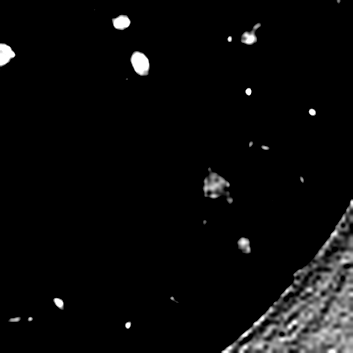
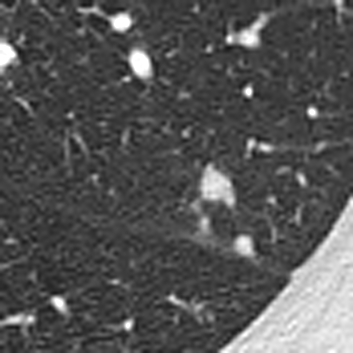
Thoracic CT, magnified axial slice, shown in a soft-tissue window and a lung window.
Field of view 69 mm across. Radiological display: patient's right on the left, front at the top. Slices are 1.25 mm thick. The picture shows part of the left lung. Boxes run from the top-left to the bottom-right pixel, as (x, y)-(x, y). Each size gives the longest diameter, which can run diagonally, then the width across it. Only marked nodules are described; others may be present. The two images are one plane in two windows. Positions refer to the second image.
FINDINGS: This slice shows two pulmonary nodules. (1) 0.6 x 0.6 cm solid nodule in the left lung, within (203, 168)-(230, 198). (2) 0.5 x 0.3 cm nodule in the left lung, close to the pleura, within (235, 237)-(255, 258).
Conclusion: Two pulmonary nodules, the largest 0.6 cm on this slice.